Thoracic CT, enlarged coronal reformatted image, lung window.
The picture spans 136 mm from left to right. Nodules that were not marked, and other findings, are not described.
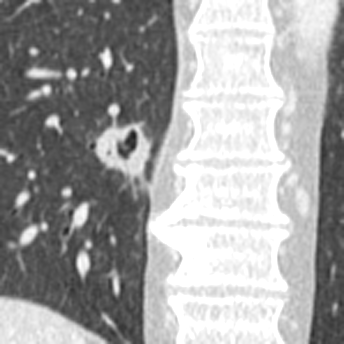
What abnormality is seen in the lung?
There is a solid nodule in the lung, measuring about 2.6 x 2.2 cm.